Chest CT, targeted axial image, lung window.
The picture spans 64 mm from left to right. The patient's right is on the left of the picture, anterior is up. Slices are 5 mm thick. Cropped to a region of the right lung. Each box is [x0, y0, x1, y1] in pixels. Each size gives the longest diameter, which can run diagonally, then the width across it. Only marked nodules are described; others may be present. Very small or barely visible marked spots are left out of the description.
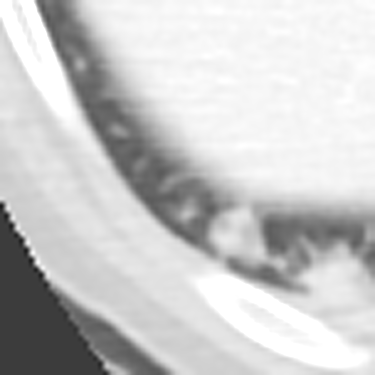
On this image: There is a solid pulmonary nodule in the right lung, abutting the pleura, measuring about 1.2 x 0.8 cm. Its bounding box is [212, 212, 268, 270].